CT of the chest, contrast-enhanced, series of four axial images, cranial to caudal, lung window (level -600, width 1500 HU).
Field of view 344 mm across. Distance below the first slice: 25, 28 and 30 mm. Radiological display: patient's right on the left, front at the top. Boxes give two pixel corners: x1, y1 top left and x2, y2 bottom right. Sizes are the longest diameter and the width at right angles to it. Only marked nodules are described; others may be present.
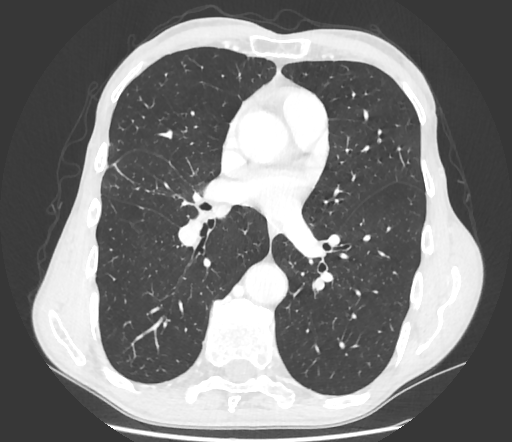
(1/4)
No nodule is recorded at this level.
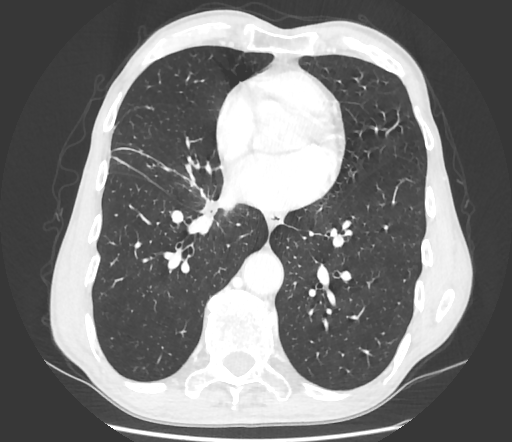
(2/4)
There is a solid nodule in the right lower zone, measuring about 14 x 10 mm. Location on the image: x1=201 y1=201 x2=219 y2=218.
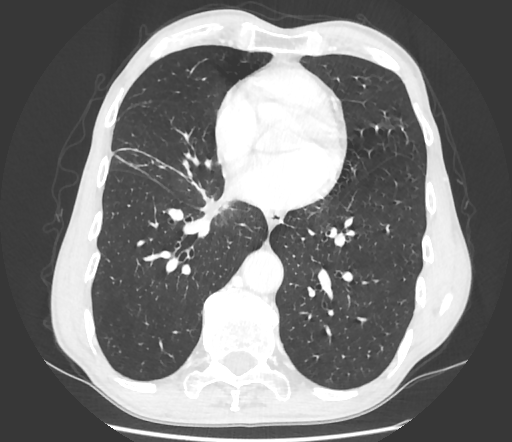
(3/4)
About 15 x 14 mm here. Location on the image: x1=201 y1=199 x2=220 y2=220.
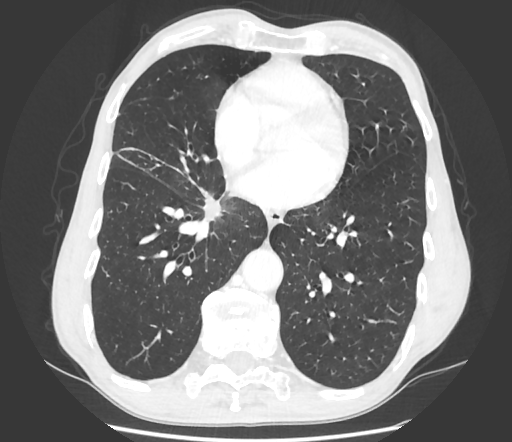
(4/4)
The nodule measures about 17 x 12 mm here. It is of uniform soft-tissue density and hides the vessels within it. Position: x1=204 y1=196 x2=221 y2=221.
Conclusion: Solid nodule in the lower zone of the right lung, up to 17 mm on these images.